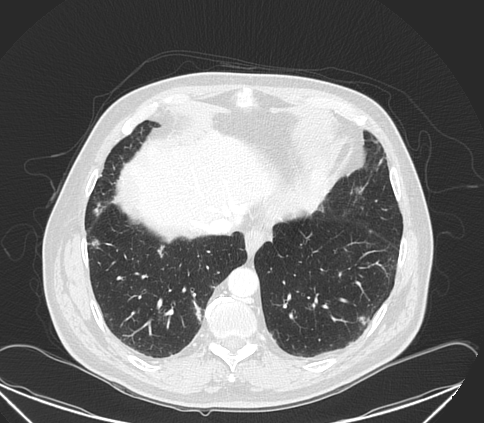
Chest CT, contrast-enhanced, axial image, lung window.
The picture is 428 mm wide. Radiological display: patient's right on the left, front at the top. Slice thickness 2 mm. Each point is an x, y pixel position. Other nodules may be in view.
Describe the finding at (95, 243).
Nodule in the right basal lung, about 6 mm.
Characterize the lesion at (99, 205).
Cluster of touching nodules or irregular nodule in the basal zone of the right lung, about 8 x 4 mm.
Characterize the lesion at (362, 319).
Nodule in the left basal lung, posteriorly, about 8 x 5 mm.